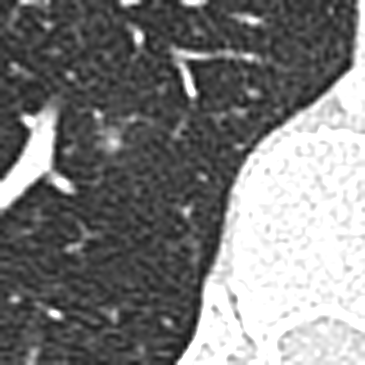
Chest CT, magnified axial image, lung window settings.
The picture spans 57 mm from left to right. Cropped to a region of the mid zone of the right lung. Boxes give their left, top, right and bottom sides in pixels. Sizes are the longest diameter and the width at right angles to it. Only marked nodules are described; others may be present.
On this image: There is a lung nodule in the right mid zone, measuring about 4 mm. Position: left=99, top=128, right=124, bottom=152.